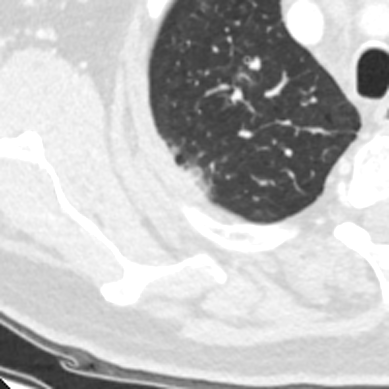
Chest CT, seven magnified axial slices from top to bottom, lung window settings.
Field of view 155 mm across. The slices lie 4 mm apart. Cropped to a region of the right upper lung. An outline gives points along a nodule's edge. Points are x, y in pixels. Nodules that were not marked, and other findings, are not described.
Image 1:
A solid lung nodule is seen in the right upper lung; it measures about 18 x 7 mm on this slice. This slice passes near its upper edge. Its outline runs through 183,164 197,187 207,197 212,197 212,181 201,167 192,161.
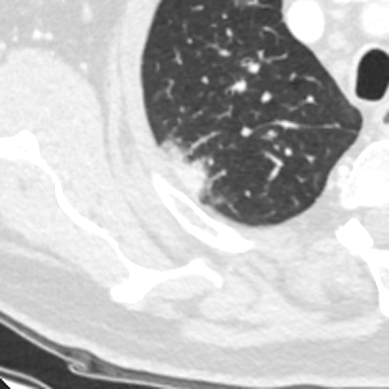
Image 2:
About 28 x 14 mm here. Its edge follows 164,143 163,148 170,166 179,180 203,202 206,197 206,185 210,178 210,172 206,166 206,156 202,155 191,159 187,149 179,141 172,139.
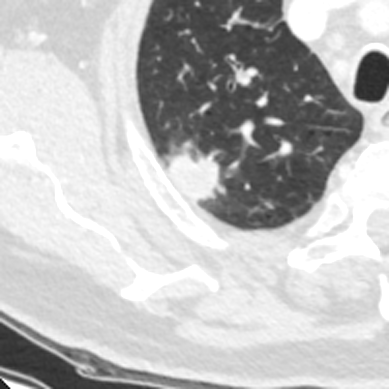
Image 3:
At this level it is about 26 x 20 mm. Its edge follows 170,155 170,177 188,199 205,202 215,198 219,189 224,191 218,180 218,164 211,155 198,155 195,159 180,151.
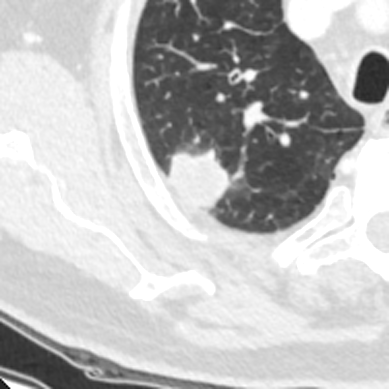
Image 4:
At this level it is about 28 x 22 mm. It is of uniform soft-tissue density and hides the vessels within it. Its edge follows 179,151 170,158 168,174 170,183 193,206 203,210 216,208 231,184 229,173 218,160 213,149 199,155.
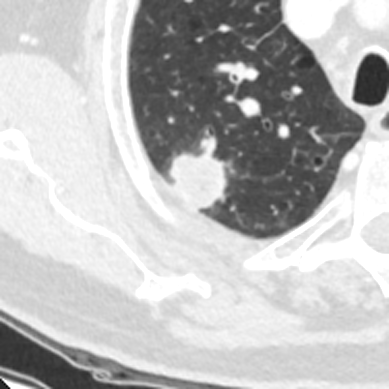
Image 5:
The lung nodule measures about 26 x 22 mm here. Its outline runs through 207,151 201,155 181,153 174,158 170,166 170,175 174,179 174,191 193,208 207,208 214,202 225,198 227,174 224,163.
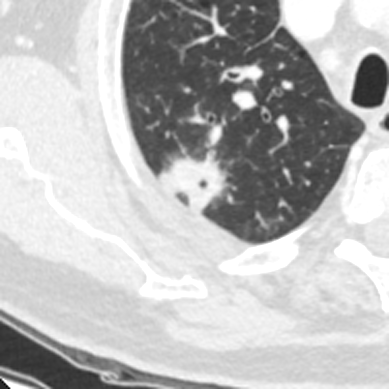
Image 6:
At this level it is about 26 x 25 mm. Its edge follows 177,151 168,157 160,179 174,195 181,196 193,210 201,212 225,185 225,180 216,165 214,152 212,151 204,159 197,159 184,151.
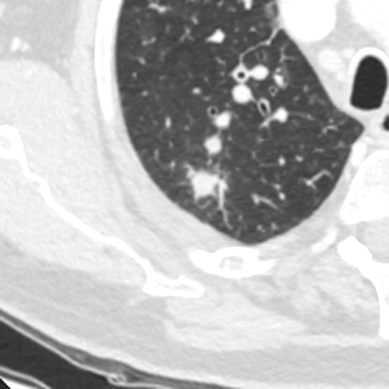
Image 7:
The lung nodule measures about 14 x 11 mm here. It is larger on the slices above. Its edge follows 216,174 201,170 193,176 195,203 214,195 214,189 220,181.
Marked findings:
Solid lung nodule in the right upper lung, up to 28 mm on these images.